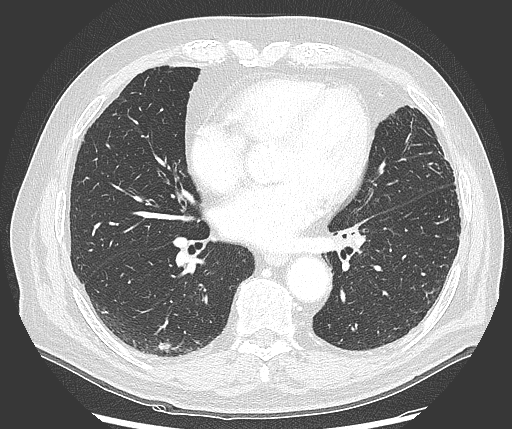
CT of the lungs, transverse slice, lung window (level -600, width 1500 HU).
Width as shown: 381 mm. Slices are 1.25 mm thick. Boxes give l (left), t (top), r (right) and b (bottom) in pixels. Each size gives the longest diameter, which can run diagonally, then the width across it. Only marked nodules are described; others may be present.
- Findings: This slice shows two pulmonary nodules. (1) Solid lung nodule, 0.9 x 0.7 cm, in the right mid zone, posterior, within l=159, t=343, r=171, b=352. (2) 2.4 x 2.0 cm solid mass in the left lung, within l=333, t=227, r=365, b=252.
- Impression: Multiple pulmonary nodules in both lungs, up to 2.4 cm here.